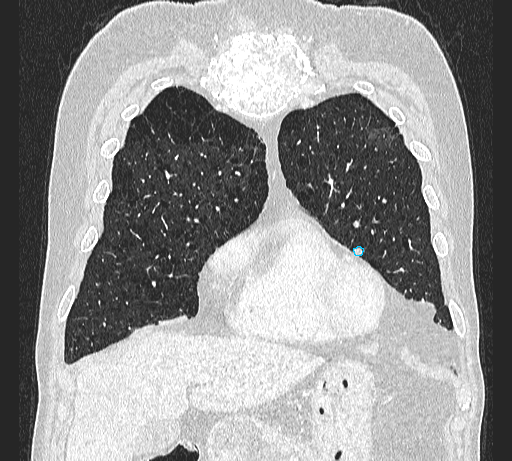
CT of the chest, contrast-enhanced, coronal reconstruction, lung window (level -500, width 1500 HU).
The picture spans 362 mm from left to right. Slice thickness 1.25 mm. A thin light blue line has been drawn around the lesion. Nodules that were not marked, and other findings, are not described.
On this image: A solid nodule is seen in the mid zone of the left lung; it measures about 0.6 x 0.5 cm on this plane.